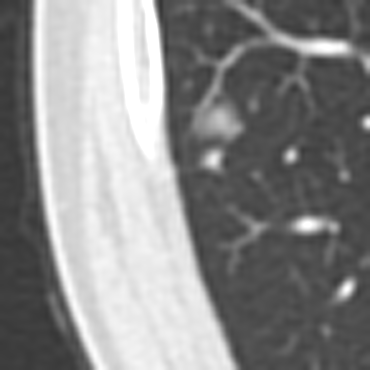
CT of the lungs, series of six enlarged axial images, cranial to caudal, lung window (level -600, width 1500 HU).
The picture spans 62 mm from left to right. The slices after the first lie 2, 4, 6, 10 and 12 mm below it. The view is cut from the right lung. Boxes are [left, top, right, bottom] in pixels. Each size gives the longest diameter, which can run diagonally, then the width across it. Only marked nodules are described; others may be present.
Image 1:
A solid pulmonary nodule is seen in the right lung; it measures about 8 mm on this slice. This slice passes near its upper edge. It lies within [203, 101, 247, 141].
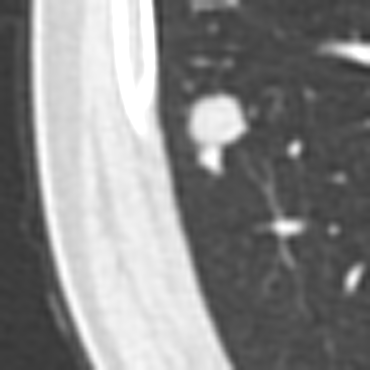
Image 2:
There is a solid pulmonary nodule in the right lung, measuring about 10 x 9 mm. It is larger on the slices below. Its bounding box is [193, 93, 247, 141].
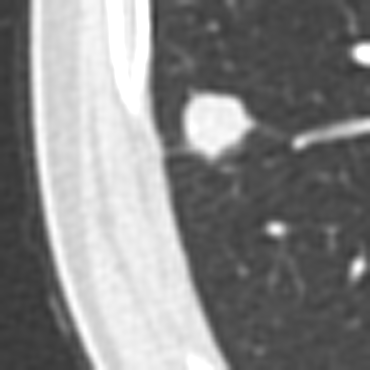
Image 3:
There is a solid pulmonary nodule in the right lung, subpleural, measuring about 13 x 12 mm. It lies within [182, 91, 257, 161].
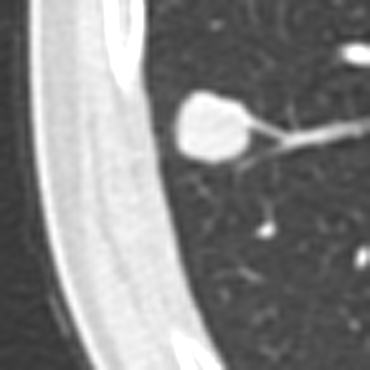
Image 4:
This slice shows a rounded solid pulmonary nodule of about 14 x 13 mm in the right lung, close to the pleura. It is dense throughout, with no ground-glass part. It lies within [177, 91, 257, 171].
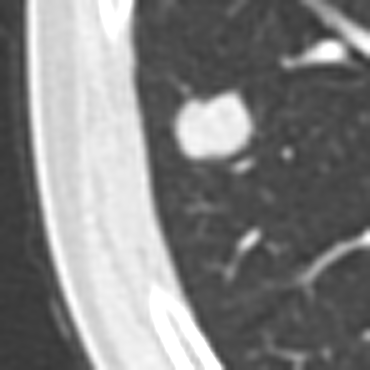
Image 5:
A rounded solid pulmonary nodule is seen in the right lung, peripheral; it measures about 14 x 13 mm on this slice. Position: [177, 92, 257, 166].
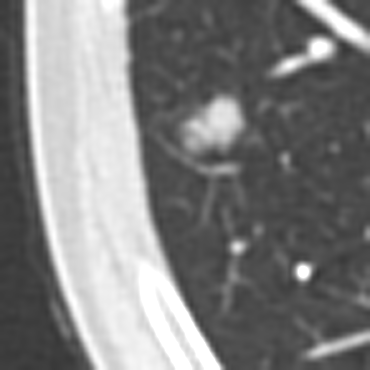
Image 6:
There is a solid pulmonary nodule in the right lung, measuring about 13 x 9 mm. It lies within [183, 91, 247, 156].
Summary: Solid pulmonary nodule in the right lung. It measures 14 x 13 mm on its widest slice and 14 mm from top to bottom, volume about 1.4 mL.